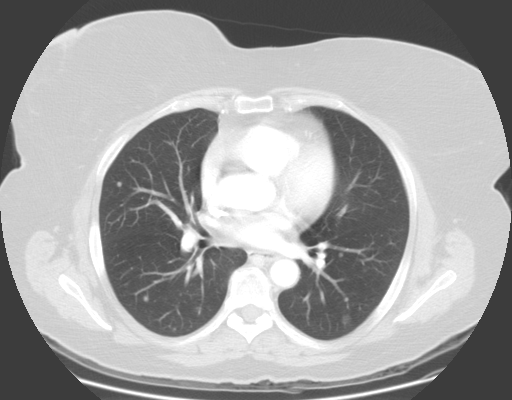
Thoracic CT, contrast-enhanced, axial image, lung window settings.
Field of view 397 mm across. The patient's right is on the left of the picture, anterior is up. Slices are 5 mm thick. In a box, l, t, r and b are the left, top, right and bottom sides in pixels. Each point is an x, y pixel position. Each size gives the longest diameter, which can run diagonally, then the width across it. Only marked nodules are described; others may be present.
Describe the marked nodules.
This slice shows five pulmonary nodules. (1) Nodule, 5 by 3 mm, in the right mid lung, at (119, 183). (2) Nodule, 5 mm, in the right mid zone, posterior, at (146, 299). (3) 5 mm nodule in the mid zone of the left lung, surrounded by aerated lung, at (340, 254). (4) Solid nodule, 8 mm, in the left mid lung, posterior, within l=342, t=314, r=350, b=324. (5) Nodule, 4 mm, in the mid zone of the left lung, posterior, away from the chest wall, at (347, 300).